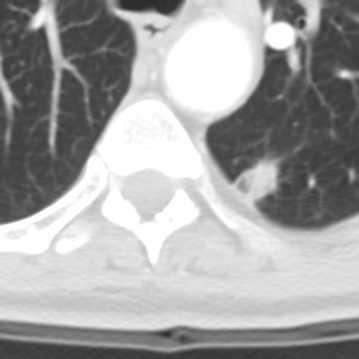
CT of the lungs, targeted axial slice, lung window settings.
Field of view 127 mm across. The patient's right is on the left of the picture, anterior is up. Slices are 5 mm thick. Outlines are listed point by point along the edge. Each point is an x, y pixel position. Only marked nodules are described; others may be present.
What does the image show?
This slice shows a solid nodule of about 1.5 x 1.3 cm in the lung.
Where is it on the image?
Outline: 272,161 260,159 251,170 245,172 244,181 252,198 261,199 276,192 277,168.